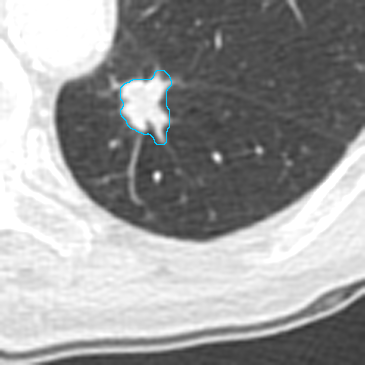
Thoracic CT, enlarged axial slice, lung window settings.
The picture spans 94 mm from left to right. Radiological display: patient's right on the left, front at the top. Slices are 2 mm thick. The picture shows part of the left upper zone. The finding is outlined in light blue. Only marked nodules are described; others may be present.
- Findings: This slice shows a solid nodule of about 1.8 x 1.2 cm in the left upper lung.
- Appearance: It is dense throughout, with no ground-glass part.
- Impression: 1.8 cm solid nodule in the left upper lung.